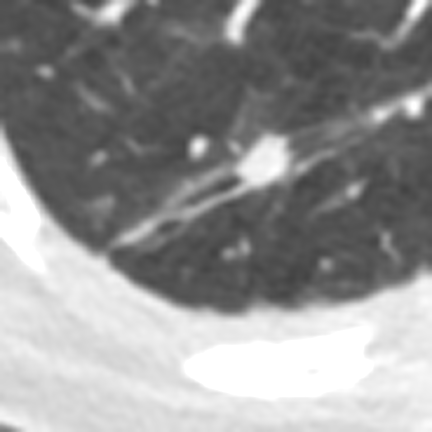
CT of the lungs, three magnified axial slices from top to bottom, lung window settings.
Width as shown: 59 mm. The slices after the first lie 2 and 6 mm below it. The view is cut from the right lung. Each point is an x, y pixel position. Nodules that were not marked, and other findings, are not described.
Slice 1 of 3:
Solid pulmonary nodule in the right lung, about 9 x 7 mm. Location on the image: (269, 162).
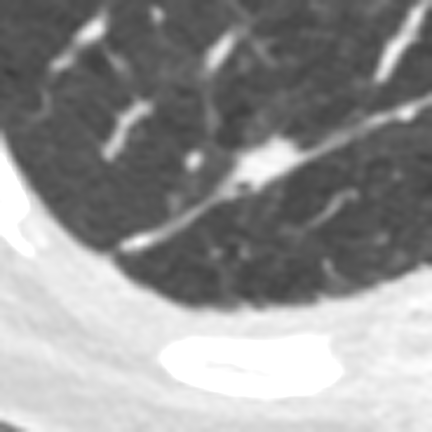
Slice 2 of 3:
A solid pulmonary nodule is seen in the right lung; it measures about 10 x 6 mm on this slice. It is of uniform soft-tissue density and hides the vessels within it.
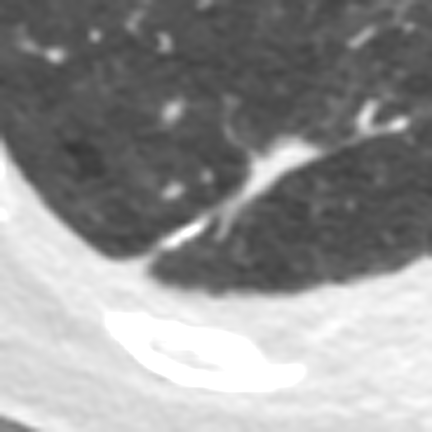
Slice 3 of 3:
A solid pulmonary nodule is seen in the right lung; it measures about 12 x 6 mm on this slice.
Impression: Solid pulmonary nodule in the right lung, up to 12 mm on these images.